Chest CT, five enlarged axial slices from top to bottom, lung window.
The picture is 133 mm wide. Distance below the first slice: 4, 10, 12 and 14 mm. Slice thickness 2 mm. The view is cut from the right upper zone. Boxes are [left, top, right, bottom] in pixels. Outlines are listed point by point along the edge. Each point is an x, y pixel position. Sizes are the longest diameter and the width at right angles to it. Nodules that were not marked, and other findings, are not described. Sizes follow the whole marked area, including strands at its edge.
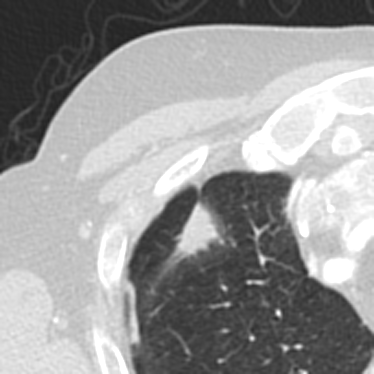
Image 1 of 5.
A solid lung nodule is seen in the upper zone of the right lung; it measures about 19 by 16 mm on this slice. It lies within [175, 202, 220, 253].
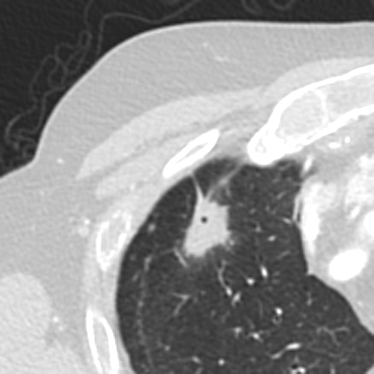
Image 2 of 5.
About 24 by 18 mm here. Position: [184, 189, 233, 257].
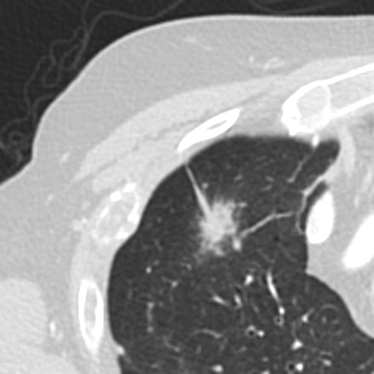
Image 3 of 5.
The lung nodule measures about 20 by 17 mm here. Its bounding box is [199, 193, 237, 242].
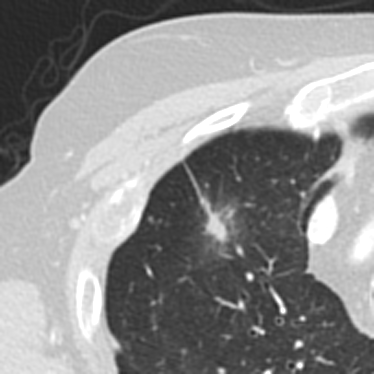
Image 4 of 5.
The lung nodule measures about 17 by 7 mm here. It is larger on the slices above. Outline: 202,199 202,205 212,217 208,233 216,235 223,242 228,232 219,221 221,215 213,212 207,200.
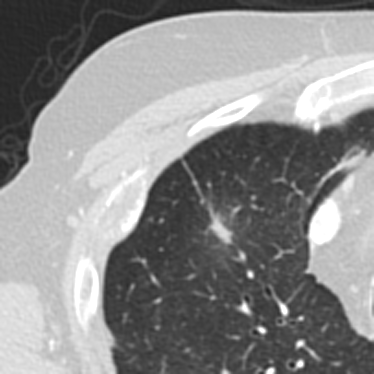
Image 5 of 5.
About 14 by 7 mm here. It is larger on the slices above. Location on the image: [210, 209, 233, 244].
IMPRESSION: Solid lung nodule in the upper zone of the right lung. It measures 24 by 18 mm on its widest slice and 18 mm from top to bottom, volume about 3 mL.